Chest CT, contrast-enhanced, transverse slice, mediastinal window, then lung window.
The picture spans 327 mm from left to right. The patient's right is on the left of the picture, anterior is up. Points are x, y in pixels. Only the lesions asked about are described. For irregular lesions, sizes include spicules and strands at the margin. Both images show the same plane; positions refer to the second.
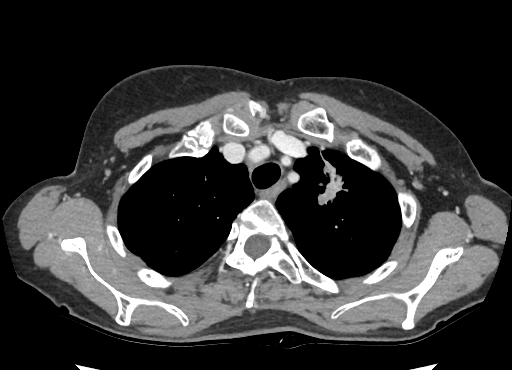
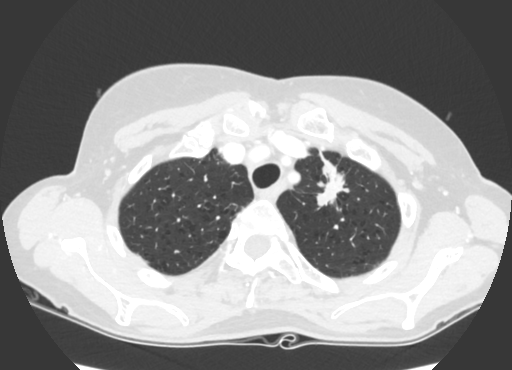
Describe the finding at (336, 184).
Lobulated or irregular solid mass in the left upper lobe, about 35 x 19 mm. It is of uniform soft-tissue density and hides the vessels within it. It is of soft-tissue attenuation, about 80 HU.